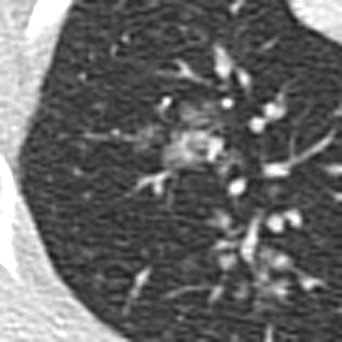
Chest CT, series of six magnified axial images, cranial to caudal, lung window (level -500, width 1500 HU).
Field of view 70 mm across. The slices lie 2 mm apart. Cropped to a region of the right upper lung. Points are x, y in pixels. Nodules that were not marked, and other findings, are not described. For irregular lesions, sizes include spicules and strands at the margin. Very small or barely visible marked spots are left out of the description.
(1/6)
At least five nodules are seen on this slice. (1) 0.6 x 0.4 cm lung nodule in the right lung, away from the chest wall, at (148, 139). (2) Solid lung nodule, 1.8 x 1.2 cm, in the right lung, at (185, 150). (3) Part-solid lung nodule, 0.5 x 0.3 cm, in the right upper zone, at (223, 222). (4) 0.6 x 0.5 cm cluster of touching nodules or irregular nodule in the right upper zone, at (227, 263). (5) 1.1 x 0.7 cm cluster of touching nodules or irregular nodule in the right lung, at (270, 290).
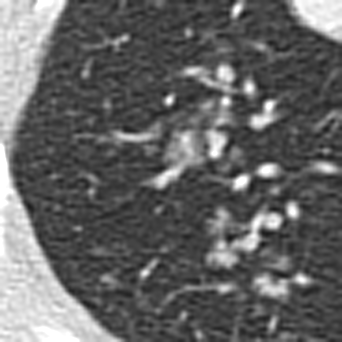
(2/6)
This slice shows at least four nodules. (1) Cluster of touching nodules or irregular nodule, 1.8 x 1.1 cm, in the right lung, at (185, 154). (2) 1.3 x 1.1 cm cluster of touching nodules or irregular nodule in the right upper lung, away from the chest wall, at (223, 257). (3) Lung nodule, 0.8 x 0.5 cm, in the right lung, at (263, 285). (4) Lung nodule, 0.5 x 0.4 cm, in the right lung, at (284, 265).
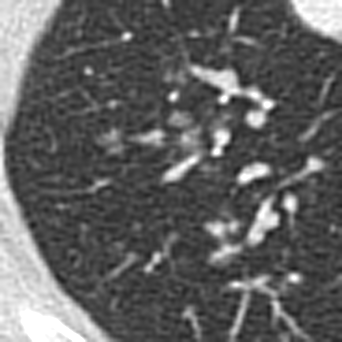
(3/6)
This slice shows a lung nodule of about 0.5 x 0.5 cm in the right upper lung. Position: (218, 231).
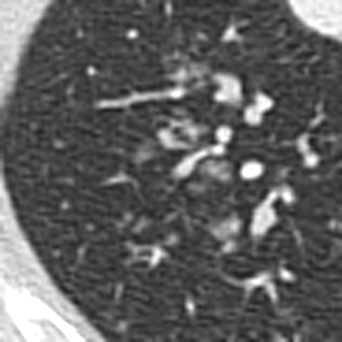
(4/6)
This slice shows at least three nodules. (1) 0.4 x 0.2 cm lung nodule in the right lung, away from the chest wall, at (142, 156). (2) Lung nodule, 0.7 x 0.5 cm, in the right lung, surrounded by aerated lung, at (198, 76). (3) Part-solid lung nodule, 0.8 x 0.6 cm, in the right upper lung, at (230, 230).
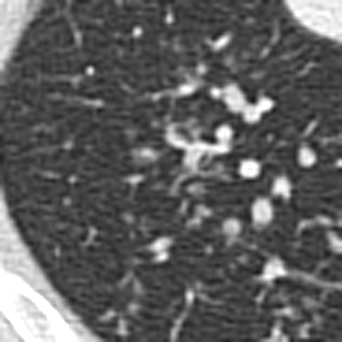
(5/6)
This slice shows at least two nodules. (1) 0.6 x 0.4 cm lung nodule in the right lung, away from the chest wall, at (204, 213). (2) Part-solid lung nodule, 0.5 x 0.4 cm, in the upper zone of the right lung, at (233, 230).
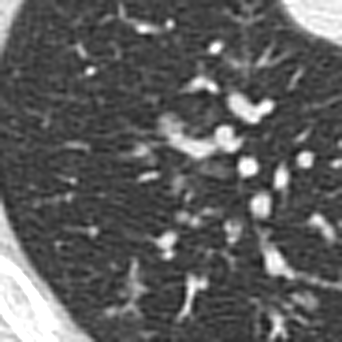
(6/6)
At least three nodules are seen on this slice. (1) 0.6 x 0.5 cm lung nodule in the right lung, at (135, 291). (2) 0.8 x 0.4 cm part-solid lung nodule in the right upper lung, at (235, 231). (3) Lung nodule, 0.7 x 0.4 cm, in the right lung, surrounded by aerated lung, at (311, 303).
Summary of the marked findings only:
Multiple pulmonary nodules in the right lung.